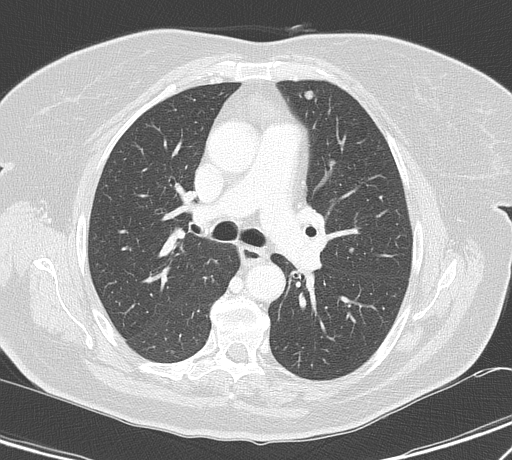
CT of the chest with intravenous contrast, transverse slice, lung window (level -600, width 1600 HU).
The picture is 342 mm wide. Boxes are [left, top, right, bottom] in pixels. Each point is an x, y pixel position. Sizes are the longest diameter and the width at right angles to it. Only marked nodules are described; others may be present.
FINDINGS: Three nodules are seen on this slice. (1) 7 mm lung nodule in the left lung, anterior, peripheral, within [305, 91, 313, 100]. (2) 5 mm lung nodule in the left lung, anteriorly, within [329, 159, 335, 166]. (3) 5 by 3 mm lung nodule in the left lung, at (351, 251).
Impression: Three pulmonary nodules in the left lung, the largest 7 mm on this slice.